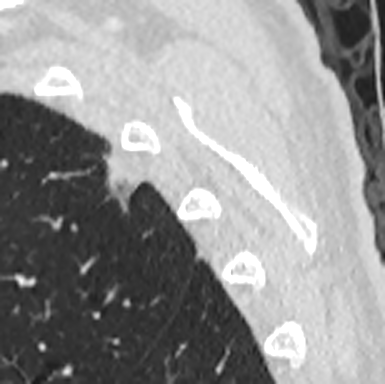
CT of the chest, targeted sagittal reformatted image, lung window.
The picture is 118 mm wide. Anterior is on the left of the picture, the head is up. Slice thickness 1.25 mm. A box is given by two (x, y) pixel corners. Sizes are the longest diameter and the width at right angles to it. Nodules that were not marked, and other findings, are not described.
Description: Nodule in the lung, about 19 x 12 mm. Position: (105, 153)-(144, 211).